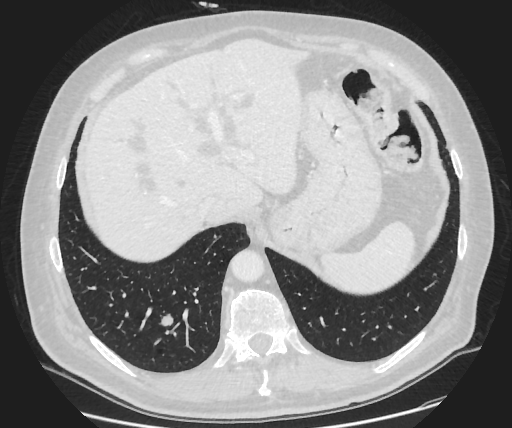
CT of the lungs, contrast-enhanced, axial image at the level of the lower lung zones, lung window settings.
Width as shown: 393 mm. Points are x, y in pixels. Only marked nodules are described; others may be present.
Solid pulmonary nodule in the right lower lobe, posterior, surrounded by aerated lung, about 12 x 9 mm. It is dense throughout, with no ground-glass part. Location on the image: (168, 321).